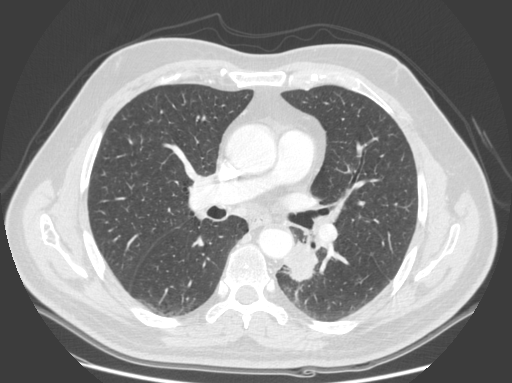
CT of the lungs, axial slice, lung window (level -600, width 1600 HU).
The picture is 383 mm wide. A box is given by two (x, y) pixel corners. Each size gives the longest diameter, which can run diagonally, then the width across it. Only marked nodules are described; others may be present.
This slice shows a solid mass of about 2.8 x 2.5 cm in the left mid lung, posteriorly, against the mediastinum or hilum. It is dense throughout, with no ground-glass part. Location on the image: (284, 243)-(317, 280).